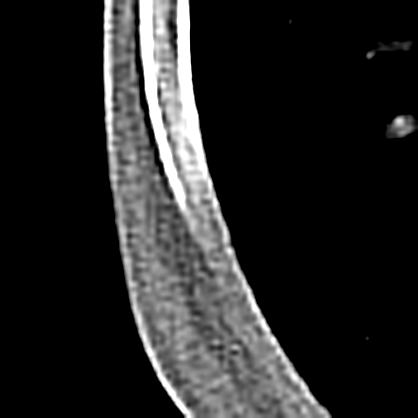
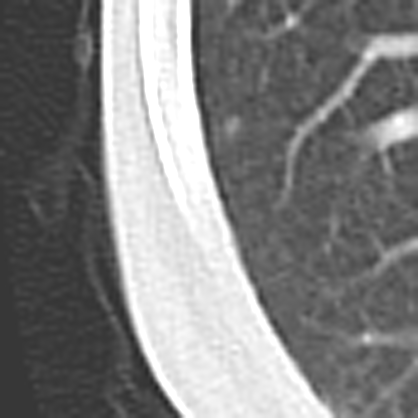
Chest CT, enlarged transverse slice, mediastinal window, then lung window.
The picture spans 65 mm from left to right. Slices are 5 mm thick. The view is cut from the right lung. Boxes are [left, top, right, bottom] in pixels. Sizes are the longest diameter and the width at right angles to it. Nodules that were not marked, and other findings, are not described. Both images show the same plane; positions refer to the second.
There is a nodule in the right lung, peripheral, measuring about 4 mm. It lies about 3 mm from the chest wall pleura. Its bounding box is [224, 117, 247, 138].